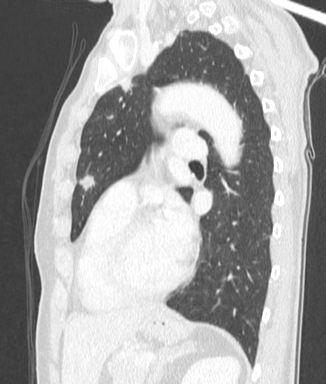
Thoracic CT, sagittal reformatted image, lung window (level -600, width 1600 HU).
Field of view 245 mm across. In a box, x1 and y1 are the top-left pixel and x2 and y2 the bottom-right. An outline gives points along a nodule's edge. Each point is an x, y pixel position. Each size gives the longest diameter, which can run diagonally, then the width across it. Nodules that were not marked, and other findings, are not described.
This plane shows three pulmonary nodules. (1) 1.3 x 1.2 cm solid nodule in the mid zone, anteriorly, outline 86,174 86,176 79,181 79,185 85,189 92,188 95,181 91,176 91,174. (2) Nodule, 0.5 x 0.3 cm, in the upper zone, anteriorly, within x1=108 y1=114 x2=114 y2=116. (3) 1.0 x 0.8 cm lesion in the upper lobe, anteriorly, within x1=120 y1=82 x2=133 y2=92.